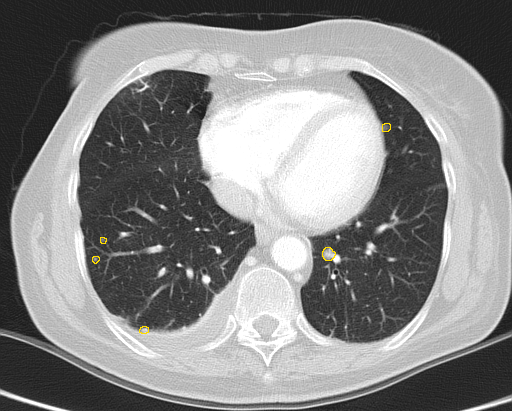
CT of the lungs, contrast-enhanced, axial image, lung window.
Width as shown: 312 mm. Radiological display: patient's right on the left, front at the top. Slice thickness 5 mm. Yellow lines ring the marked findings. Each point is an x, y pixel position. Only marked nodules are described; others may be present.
- Findings: There are five pulmonary nodules on this slice. (1) 0.4 x 0.3 cm nodule in the right lower zone, posterior, close to the pleura, at (95, 259). (2) 0.3 x 0.3 cm nodule in the lower zone of the right lung, at (103, 240). (3) 0.5 x 0.4 cm nodule in the right lower lung, posterior, abutting the pleura, at (144, 329). (4) Nodule, 0.7 x 0.7 cm, in the left lower zone, at (328, 254). (5) 0.5 x 0.4 cm nodule in the left lower zone, anteriorly, at (386, 127).
- Impression: Multiple pulmonary nodules in both lungs, up to 0.7 cm here.